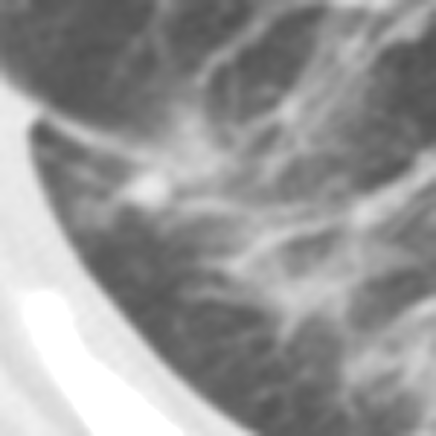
CT of the chest, enlarged transverse slice, lung window (level -600, width 1500 HU).
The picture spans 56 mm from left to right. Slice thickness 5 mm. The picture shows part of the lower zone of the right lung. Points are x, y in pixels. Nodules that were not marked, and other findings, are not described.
On this image: Solid nodule in the lower zone of the right lung, about 6 mm. Location on the image: (154, 193).